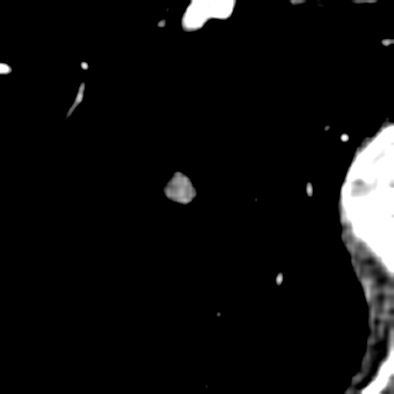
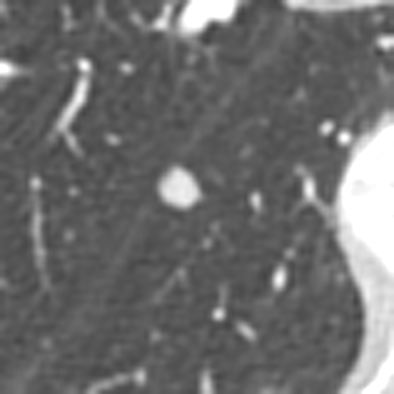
CT of the lungs, magnified axial image, shown in a soft-tissue window and a lung window.
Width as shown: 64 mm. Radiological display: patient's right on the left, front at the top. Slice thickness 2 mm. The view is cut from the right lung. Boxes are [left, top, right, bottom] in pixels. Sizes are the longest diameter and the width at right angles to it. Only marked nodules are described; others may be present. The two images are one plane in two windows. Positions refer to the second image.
There is a solid lung nodule in the right lung, away from the chest wall, measuring about 7 mm. It is of uniform soft-tissue density and hides the vessels within it. Position: [160, 171, 202, 213].